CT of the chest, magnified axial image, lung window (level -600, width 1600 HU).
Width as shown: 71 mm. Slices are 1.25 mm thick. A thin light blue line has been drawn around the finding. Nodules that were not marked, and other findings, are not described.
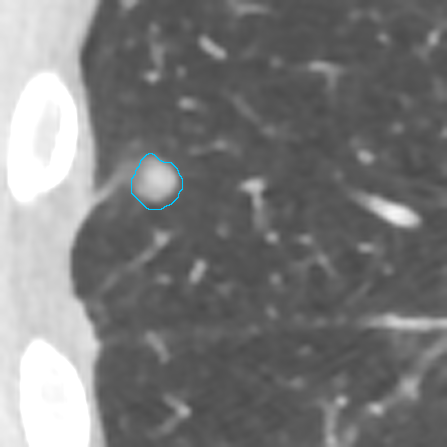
There is a solid nodule in the lung, measuring about 8 mm.